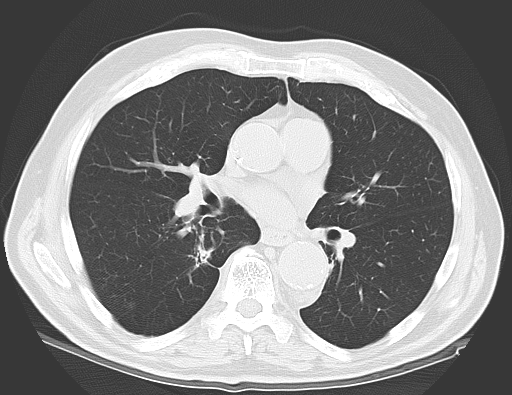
CT of the lungs, axial image, lung window (level -600, width 1500 HU).
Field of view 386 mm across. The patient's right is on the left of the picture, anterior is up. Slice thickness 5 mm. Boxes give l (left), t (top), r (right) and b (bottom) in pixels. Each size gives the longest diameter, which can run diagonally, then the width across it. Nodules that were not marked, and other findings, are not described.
Findings: There is a lung nodule in the right mid lung, measuring about 20 by 13 mm. Position: l=195, t=244, r=214, b=267.